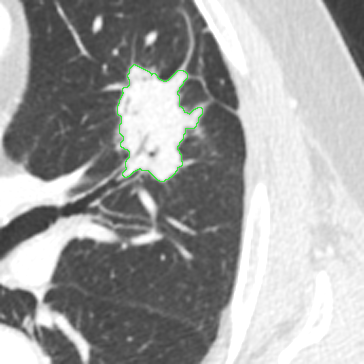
Thoracic CT, enlarged axial slice, lung window (level -600, width 1500 HU).
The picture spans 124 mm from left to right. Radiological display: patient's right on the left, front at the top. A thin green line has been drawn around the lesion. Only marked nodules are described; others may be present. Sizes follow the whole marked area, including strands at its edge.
{"findings": "This slice shows an irregular solid mass of about 40 by 31 mm in the lung.", "appearance": "It is dense throughout, with no ground-glass part.", "impression": "40 mm solid mass in the lung."}